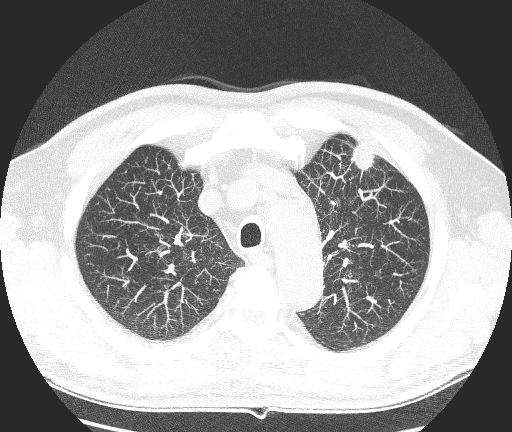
CT of the lungs, axial maximum intensity projection, 11 mm slab, lung window settings.
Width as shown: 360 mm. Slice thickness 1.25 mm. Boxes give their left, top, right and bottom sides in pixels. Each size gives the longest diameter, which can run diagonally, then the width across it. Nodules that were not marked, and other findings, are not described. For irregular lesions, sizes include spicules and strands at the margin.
This projection shows an irregular solid nodule of about 2.6 x 2.3 cm in the upper zone of the left lung, anterior. Position: left=347, top=136, right=379, bottom=172.